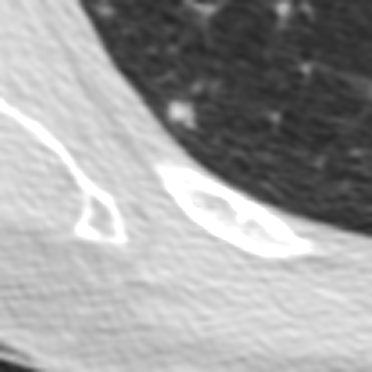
Thoracic CT, magnified axial image, lung window (level -450, width 1500 HU).
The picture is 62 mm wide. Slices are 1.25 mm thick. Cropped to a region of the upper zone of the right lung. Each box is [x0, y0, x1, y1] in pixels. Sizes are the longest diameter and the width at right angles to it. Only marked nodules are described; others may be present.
Findings: Lung nodule in the right upper lung, about 0.4 x 0.3 cm. Its bounding box is [173, 105, 190, 125].